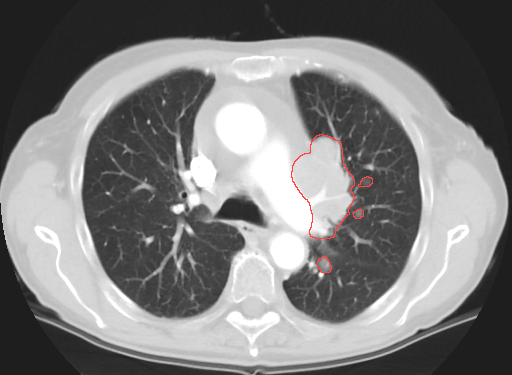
CT of the lungs, axial slice, lung window.
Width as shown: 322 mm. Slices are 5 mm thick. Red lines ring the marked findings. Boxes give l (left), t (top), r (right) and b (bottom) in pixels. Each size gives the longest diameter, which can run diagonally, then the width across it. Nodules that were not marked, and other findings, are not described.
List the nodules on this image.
There are four pulmonary lesions on this slice. (1) 6.5 x 3.8 cm solid mass in the left upper lobe, abutting the mediastinal or hilar structures, within l=292, t=135, r=353, b=237. (2) 1.0 x 0.7 cm solid nodule in the left lung, posteriorly, within l=318, t=257, r=330, b=271. (3) Nodule, 0.6 x 0.5 cm, in the left upper lung, within l=354, t=210, r=362, b=217. (4) 0.9 x 0.5 cm nodule in the left lung, away from the chest wall, within l=359, t=177, r=371, b=185.